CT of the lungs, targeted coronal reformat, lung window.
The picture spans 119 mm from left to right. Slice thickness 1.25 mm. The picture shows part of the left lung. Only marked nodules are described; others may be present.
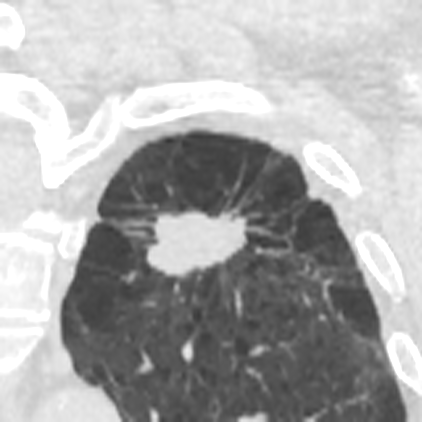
On this image: A solid lung mass is seen in the left lung; it measures about 29 x 20 mm on this plane. It is of uniform soft-tissue density and hides the vessels within it.